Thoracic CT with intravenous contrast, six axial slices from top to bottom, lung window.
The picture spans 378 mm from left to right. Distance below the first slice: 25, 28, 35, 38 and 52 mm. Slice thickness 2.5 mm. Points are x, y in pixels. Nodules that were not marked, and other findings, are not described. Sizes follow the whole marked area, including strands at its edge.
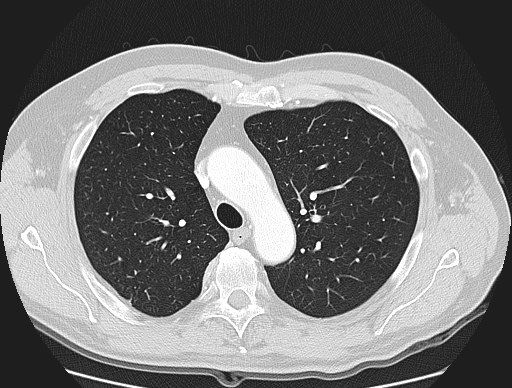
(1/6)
No nodule is recorded at this level.
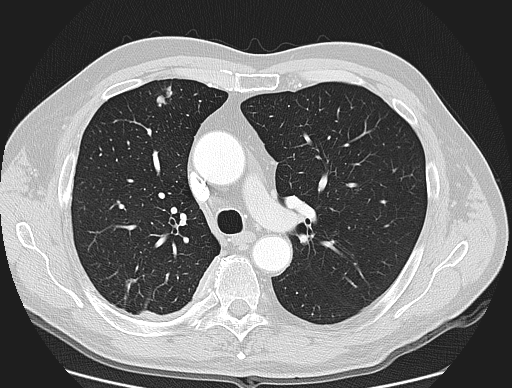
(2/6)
There is a solid pulmonary nodule in the right lung, anteriorly, measuring about 14 by 7 mm. It lies at (162, 99).
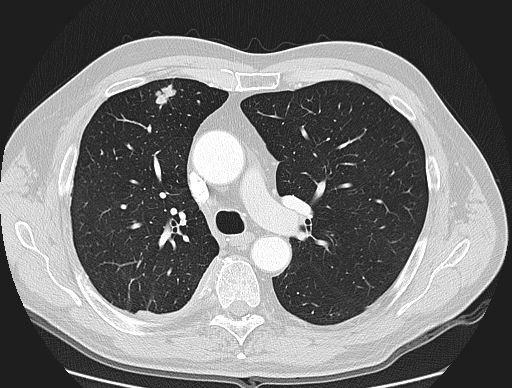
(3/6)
At this level it is about 19 by 12 mm. Position: (162, 96).
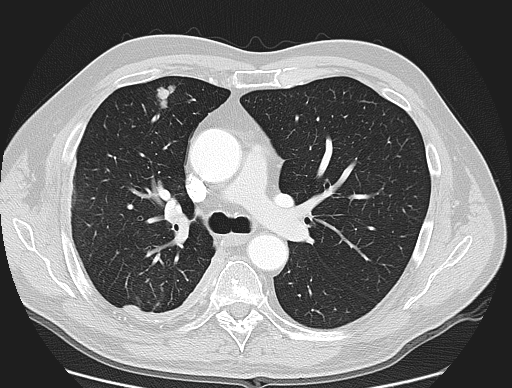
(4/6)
At this level it is about 20 by 14 mm. Position: (163, 94).
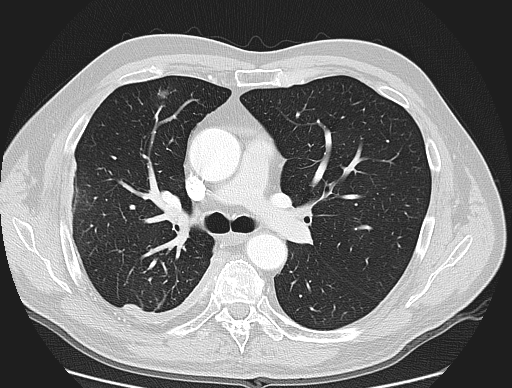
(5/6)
The pulmonary nodule measures about 7 mm here. Location on the image: (164, 94).
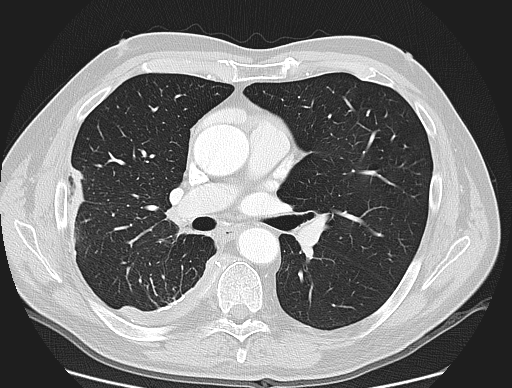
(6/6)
No nodule is marked on this slice.
Impression: Solid pulmonary nodule in the right lung, up to 20 mm on these images.